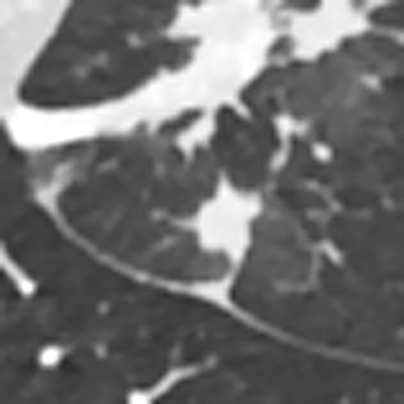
CT of the lungs, targeted transverse slice, lung window settings.
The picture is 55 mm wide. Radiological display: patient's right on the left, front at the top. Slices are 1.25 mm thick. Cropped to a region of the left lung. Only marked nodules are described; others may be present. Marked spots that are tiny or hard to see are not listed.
Findings: There is a solid pulmonary nodule in the left lung, surrounded by aerated lung, measuring about 1.2 x 0.9 cm. It is dense throughout, with no ground-glass part.
IMPRESSION: Left lung: solid pulmonary nodule, 1.2 cm.